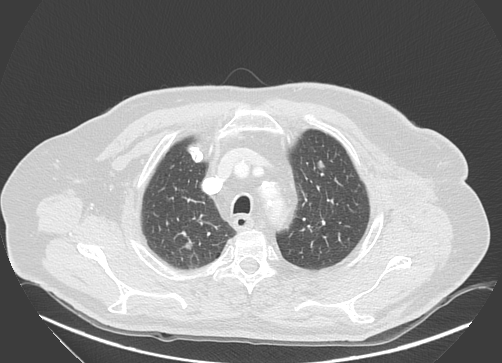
Chest CT, contrast-enhanced, series of six axial images, cranial to caudal, lung window.
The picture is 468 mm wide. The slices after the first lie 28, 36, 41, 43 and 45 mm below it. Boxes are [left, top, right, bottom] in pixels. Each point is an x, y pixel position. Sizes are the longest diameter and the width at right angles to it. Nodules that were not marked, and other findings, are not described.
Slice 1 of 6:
A round nodule is seen in the right apical zone, posteriorly, away from the chest wall; it measures about 7 mm on this slice. Position: [186, 242, 192, 249].
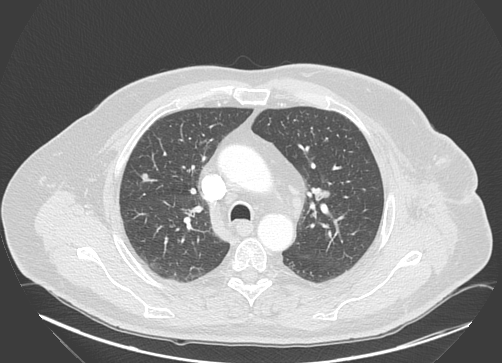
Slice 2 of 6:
This slice shows a nodule of about 6 mm in the right upper lung, surrounded by aerated lung. Position: (145, 176).
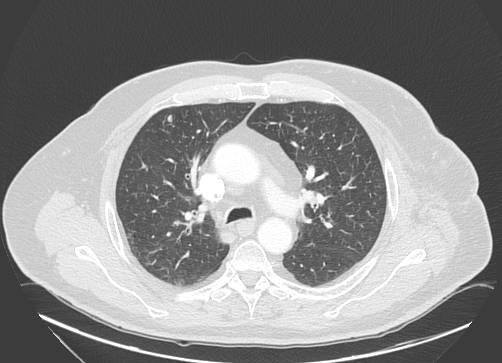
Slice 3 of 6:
Nodule in the right upper zone, anteriorly, peripheral, about 6 mm. Position: (170, 118).
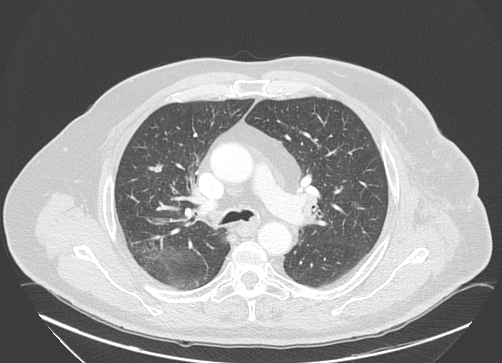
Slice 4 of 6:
This slice shows a nodule of about 6 mm in the right lung, away from the chest wall. Position: [155, 167, 161, 171].
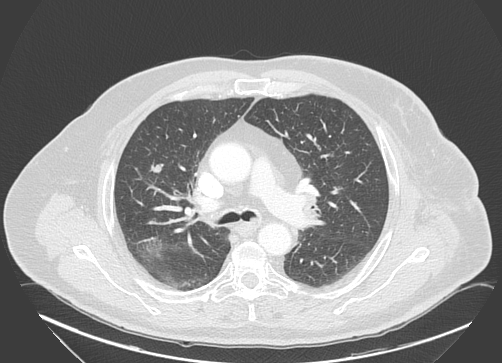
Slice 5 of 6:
A nodule is seen in the right lung, surrounded by aerated lung; it measures about 6 mm on this slice. Location on the image: [155, 165, 161, 171].
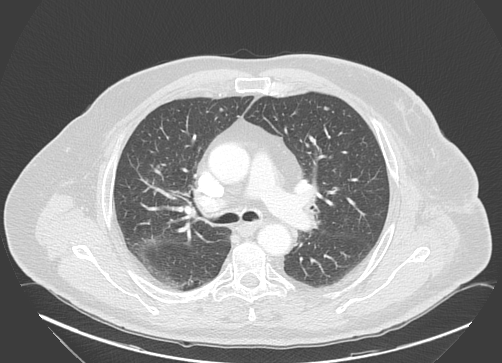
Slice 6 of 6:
This slice shows two pulmonary nodules. (1) 4 mm nodule in the right lung, anterior, peripheral, at (221, 109). (2) 4 mm nodule in the left lung, anterior, at (327, 109).
IMPRESSION: These slices show multiple nodules in both lungs.